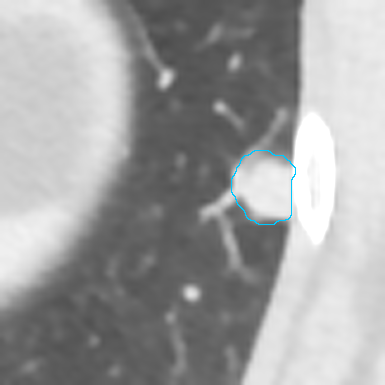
Chest CT, enlarged axial slice, lung window.
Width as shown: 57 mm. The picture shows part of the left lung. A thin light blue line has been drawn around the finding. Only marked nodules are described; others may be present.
There is a solid nodule in the left lung, measuring about 11 x 10 mm.